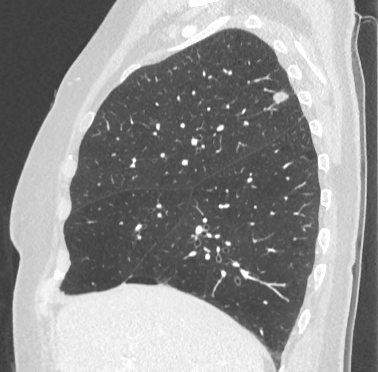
Chest CT, sagittal reconstruction, lung window (level -600, width 1600 HU).
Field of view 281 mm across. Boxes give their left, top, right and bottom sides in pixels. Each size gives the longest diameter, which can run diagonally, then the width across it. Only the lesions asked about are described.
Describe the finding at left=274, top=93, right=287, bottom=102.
Solid nodule in the upper lung, posteriorly, about 10 by 7 mm.